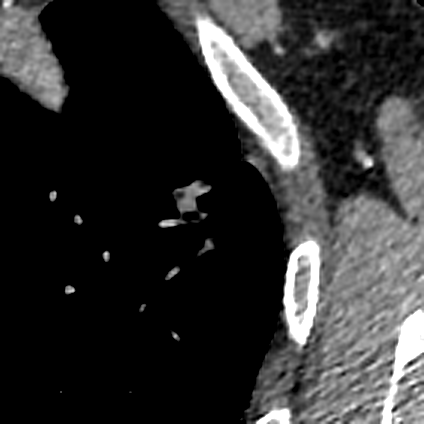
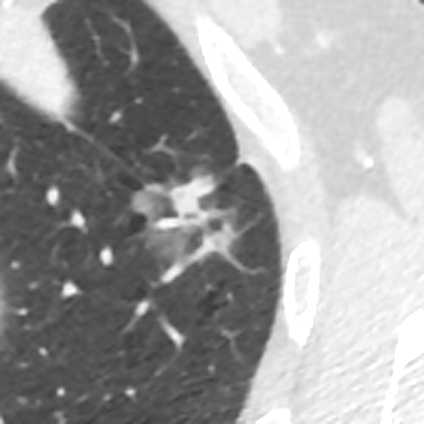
CT of the lungs, magnified axial image, mediastinal window, then lung window.
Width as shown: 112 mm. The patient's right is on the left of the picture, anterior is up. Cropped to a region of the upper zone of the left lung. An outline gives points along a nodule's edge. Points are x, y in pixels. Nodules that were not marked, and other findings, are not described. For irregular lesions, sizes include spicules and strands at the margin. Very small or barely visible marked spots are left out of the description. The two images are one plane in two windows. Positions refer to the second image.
- Findings: A solid lung nodule is seen in the upper zone of the left lung, subpleural; it measures about 22 by 20 mm on this slice.
- Position: Its edge follows 210,179 172,192 170,201 182,215 159,222 199,227 203,249 195,259 232,243 232,228 215,232 211,219 199,210 199,201 211,191.
- Impression: Left upper zone: solid lung nodule, 22 mm.